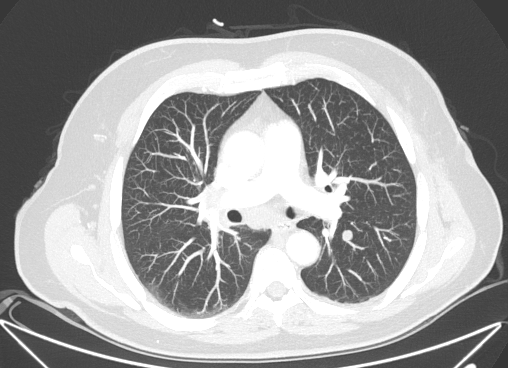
CT of the lungs, contrast-enhanced, 10 mm axial MIP, lung window settings.
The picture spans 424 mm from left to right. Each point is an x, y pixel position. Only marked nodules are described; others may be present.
Description: This projection shows a rounded solid nodule of about 11 x 10 mm in the left mid zone. It lies at (348, 235).
Conclusion: Solid nodule in the mid zone of the left lung, 11 mm.